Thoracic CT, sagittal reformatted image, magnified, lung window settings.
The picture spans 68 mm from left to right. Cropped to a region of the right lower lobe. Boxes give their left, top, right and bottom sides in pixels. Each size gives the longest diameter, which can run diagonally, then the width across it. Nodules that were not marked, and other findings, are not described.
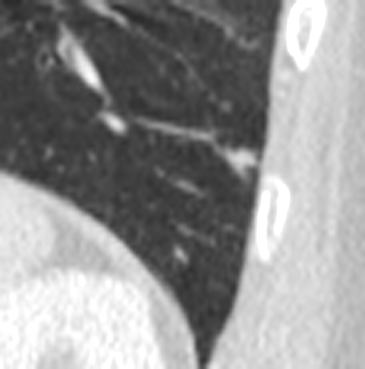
A nodule is seen in the right lower lobe; it measures about 4 mm on this plane. Location on the image: left=235, top=150, right=251, bottom=165.